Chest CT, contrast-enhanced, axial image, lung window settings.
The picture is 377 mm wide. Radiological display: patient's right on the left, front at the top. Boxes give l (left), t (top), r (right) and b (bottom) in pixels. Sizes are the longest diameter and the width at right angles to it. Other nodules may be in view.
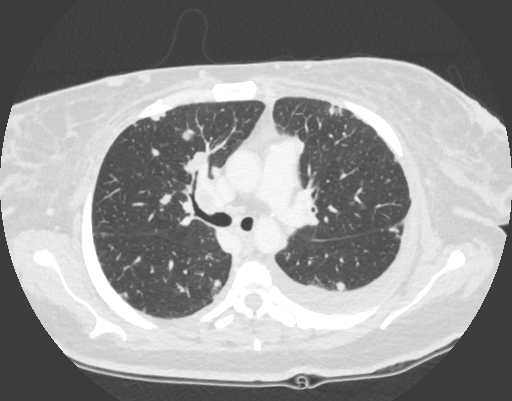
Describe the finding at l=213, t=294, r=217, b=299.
Nodule in the right lung, posteriorly, about 5 x 3 mm.
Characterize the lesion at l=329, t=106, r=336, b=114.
Solid nodule in the left mid zone, anteriorly, about 6 mm.
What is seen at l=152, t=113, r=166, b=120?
Nodule in the right lung, anterior, about 11 x 5 mm.